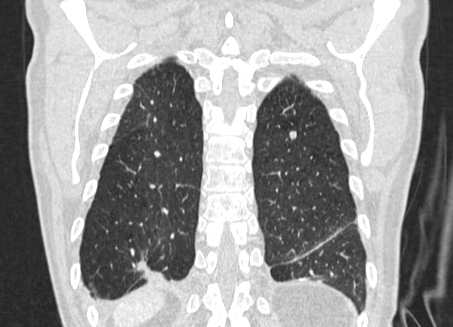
CT of the chest, coronal reformat, lung window settings.
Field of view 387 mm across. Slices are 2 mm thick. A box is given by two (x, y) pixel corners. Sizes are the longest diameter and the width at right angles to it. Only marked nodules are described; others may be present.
Findings: This plane shows a solid nodule of about 8 x 6 mm in the left lung. It is of uniform soft-tissue density and hides the vessels within it. Position: (290, 131)-(296, 138).
Summary: Left lung: solid nodule, 8 mm.